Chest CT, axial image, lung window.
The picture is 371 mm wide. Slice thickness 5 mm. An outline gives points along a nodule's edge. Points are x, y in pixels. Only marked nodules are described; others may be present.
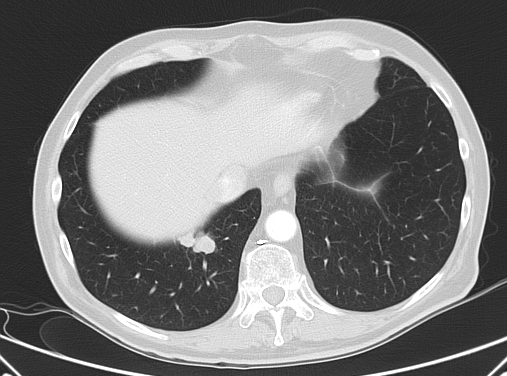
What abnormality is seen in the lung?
A solid lung mass is seen in the right lower lobe; it measures about 2.9 x 1.8 cm on this slice.
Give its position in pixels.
Its outline runs through 215,250 215,242 208,236 209,234 202,229 195,234 194,231 191,231 178,239 181,245 186,247 191,247 196,252 202,252 208,254 214,252.